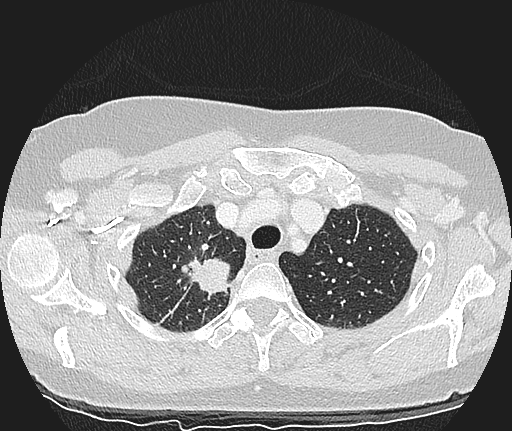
Chest CT with intravenous contrast, axial slice through the upper lungs, lung window.
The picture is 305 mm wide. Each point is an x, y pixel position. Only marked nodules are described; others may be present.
There is a lobulated or irregular solid nodule in the right upper lobe, measuring about 29 x 22 mm. It is of uniform soft-tissue density and hides the vessels within it. It lies at (213, 275).